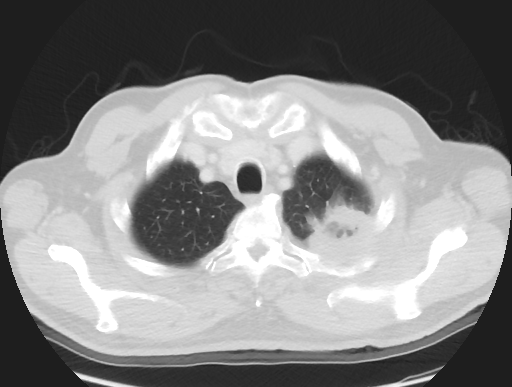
Thoracic CT, six axial slices from top to bottom, lung window (level -450, width 1500 HU).
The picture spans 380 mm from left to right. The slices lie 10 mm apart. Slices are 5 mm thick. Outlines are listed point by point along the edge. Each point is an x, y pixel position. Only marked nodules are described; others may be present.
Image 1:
A mass is seen in the left upper zone, posteriorly; it measures about 5.4 x 4.7 cm on this slice. Its outline runs through 339,196 333,202 326,201 319,217 305,216 312,229 304,238 305,242 330,260 339,260 359,247 370,236 374,224 371,216 353,204 346,204.
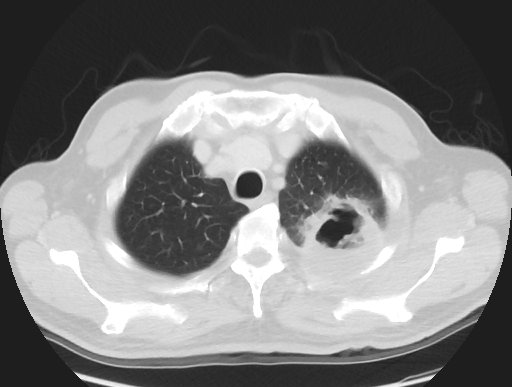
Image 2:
The mass measures about 6.5 x 4.9 cm here. Its outline runs through 298,225 302,245 313,255 326,259 371,257 377,253 384,238 371,215 371,207 347,195 344,198 327,195 321,206.
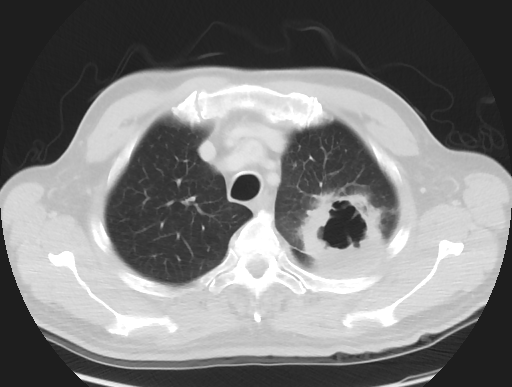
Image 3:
At this level it is about 7.3 x 7.0 cm. This is its widest level. It contains an air-filled cavity. Its edge follows 341,187 342,196 336,188 311,195 312,206 297,235 311,269 348,277 367,270 381,255 386,244 381,222 387,207 373,204 369,193 347,195.
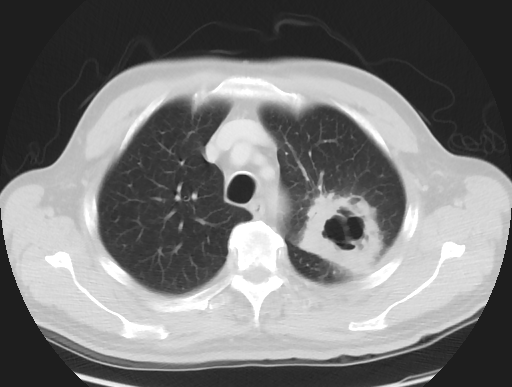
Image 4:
About 7.1 x 6.2 cm here. There is cavitation within it. Its outline runs through 321,194 312,200 303,226 292,237 291,243 322,257 350,276 367,270 386,247 377,224 376,207 356,196 339,196 334,192.
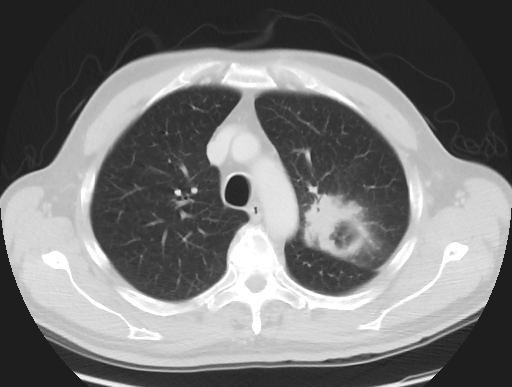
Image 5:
At this level it is about 6.2 x 4.6 cm. Its outline runs through 304,213 304,243 307,246 354,263 354,259 361,251 380,247 381,240 370,230 367,209 355,200 346,200 342,195 323,194 315,199.
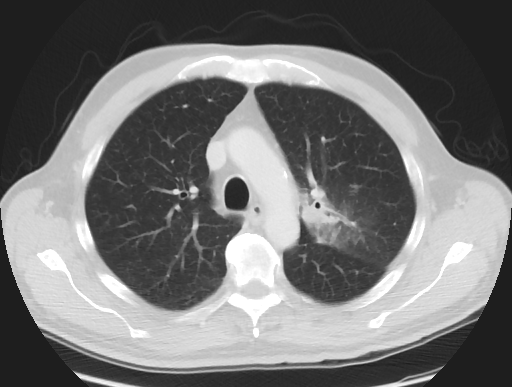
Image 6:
About 5.0 x 3.0 cm here. Its outline runs through 303,210 304,221 316,240 327,242 337,248 363,240 359,228 347,218 344,209 336,209 329,204 319,209 320,211 313,207 306,207.
Summary: Cavitating mass in the upper zone of the left lung, up to 7.3 cm on these images.